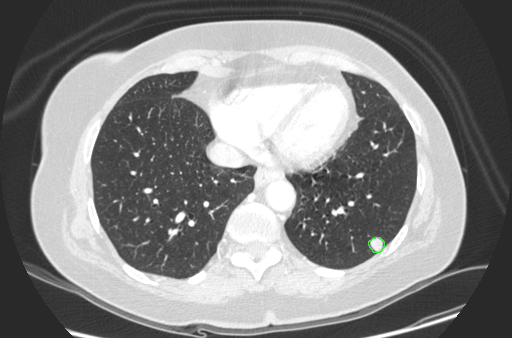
Thoracic CT, axial slice, lung window.
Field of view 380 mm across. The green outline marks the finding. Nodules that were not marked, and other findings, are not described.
On this image: There is a rounded solid nodule in the left lower lung, posterior, against the costal pleura, measuring about 11 x 11 mm.
Conclusion: 11 mm solid nodule in the left lower lung.